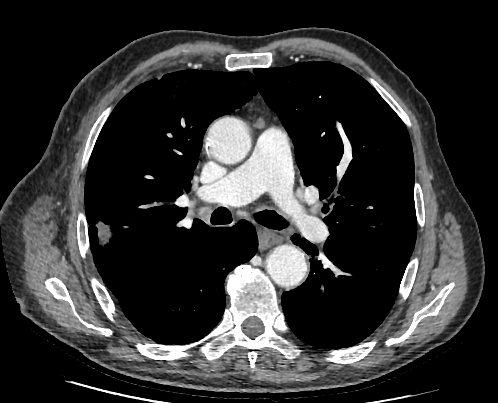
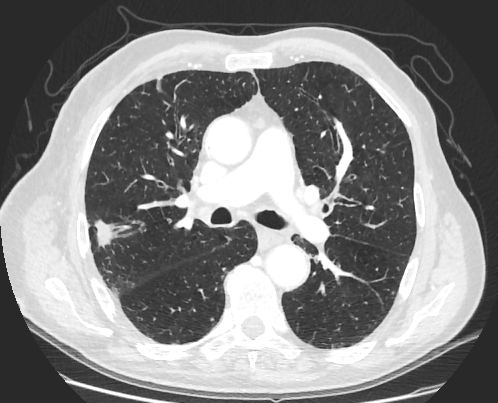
CT of the chest with intravenous contrast, axial image, mediastinal window, then lung window.
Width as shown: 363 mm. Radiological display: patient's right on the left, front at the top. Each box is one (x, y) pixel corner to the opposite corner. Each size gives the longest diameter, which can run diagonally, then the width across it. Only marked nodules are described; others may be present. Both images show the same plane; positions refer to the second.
There is a solid pulmonary nodule in the right mid zone, subpleural, measuring about 2.0 x 1.4 cm. It is dense throughout, with no ground-glass part. Distance to the pleura is about 4 mm. It lies within (95, 220) to (115, 247).